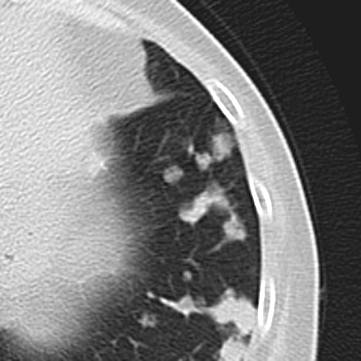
CT of the lungs, transverse slice, magnified, lung window settings.
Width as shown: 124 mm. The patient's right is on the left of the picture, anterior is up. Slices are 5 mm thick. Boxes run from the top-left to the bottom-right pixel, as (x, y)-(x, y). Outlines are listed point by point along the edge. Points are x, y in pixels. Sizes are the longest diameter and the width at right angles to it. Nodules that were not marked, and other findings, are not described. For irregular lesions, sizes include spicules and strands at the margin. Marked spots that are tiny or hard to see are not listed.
- Findings: This slice shows at least six nodules. (1) 7 x 5 mm nodule, outline (143, 318) (143, 325) (146, 327) (160, 322) (159, 315) (147, 313). (2) 9 x 6 mm nodule, surrounded by aerated lung, outline (185, 168) (171, 166) (162, 173) (162, 177) (166, 183) (173, 185) (183, 176). (3) 4 mm nodule, surrounded by aerated lung, within (182, 272)-(193, 282). (4) 18 x 13 mm irregular nodule or cluster of touching nodules, outline (212, 178) (208, 179) (203, 190) (192, 199) (191, 204) (181, 209) (184, 222) (200, 222) (210, 208) (228, 207) (226, 196). (5) 18 x 10 mm solid nodule, within (196, 127)-(233, 170). (6) Solid nodule, 10 x 7 mm, outline (230, 213) (221, 226) (233, 239) (242, 239) (246, 235) (243, 224) (235, 214).